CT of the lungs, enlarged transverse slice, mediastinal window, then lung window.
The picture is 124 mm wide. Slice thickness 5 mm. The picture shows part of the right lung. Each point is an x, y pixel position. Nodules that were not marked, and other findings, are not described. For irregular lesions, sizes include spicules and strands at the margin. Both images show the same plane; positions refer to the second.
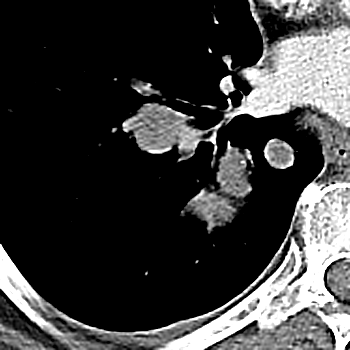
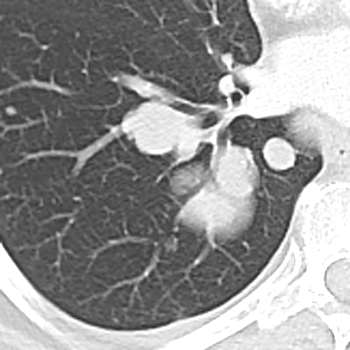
- Findings: This slice shows at least three lesions. (1) 0.5 x 0.3 cm lung nodule in the right lung, surrounded by aerated lung, at (12, 110). (2) 3.8 x 3.4 cm irregular mass or group of merging nodules in the right lung, at (223, 200). (3) 1.2 x 1.1 cm lung nodule in the right lung, at (278, 154).